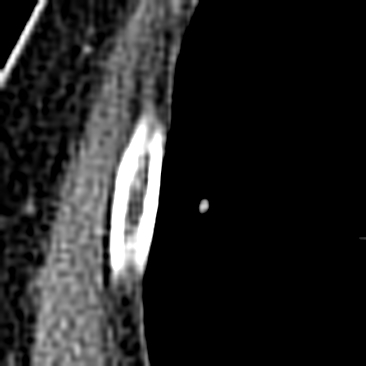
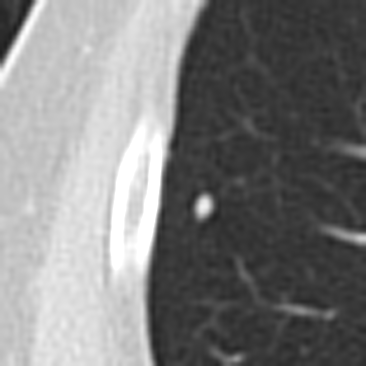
Thoracic CT, axial image, magnified, shown in a soft-tissue window and a lung window.
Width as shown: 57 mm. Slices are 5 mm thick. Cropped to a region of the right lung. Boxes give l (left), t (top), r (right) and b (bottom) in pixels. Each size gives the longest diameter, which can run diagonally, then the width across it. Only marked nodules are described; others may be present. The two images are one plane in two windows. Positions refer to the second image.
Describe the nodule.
Pulmonary nodule in the right lung, subpleural, about 6 by 4 mm.
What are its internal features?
It lies about 5 mm from the chest wall pleura.
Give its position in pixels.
Its bounding box is l=192, t=192, r=220, b=224.